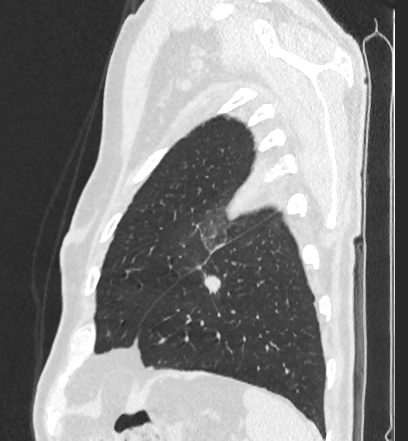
CT of the lungs without contrast, sagittal reformatted image, lung window.
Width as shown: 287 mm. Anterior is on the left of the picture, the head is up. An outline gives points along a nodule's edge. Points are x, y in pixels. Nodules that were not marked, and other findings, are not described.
Description: A solid nodule is seen in the lower lung; it measures about 1.3 x 1.2 cm on this plane. It is of uniform soft-tissue density and hides the vessels within it. Its outline runs through (205, 279) (204, 285) (207, 286) (208, 291) (217, 292) (221, 283) (220, 279) (216, 276) (211, 276).
Summary: 1.3 cm solid nodule in the lower zone.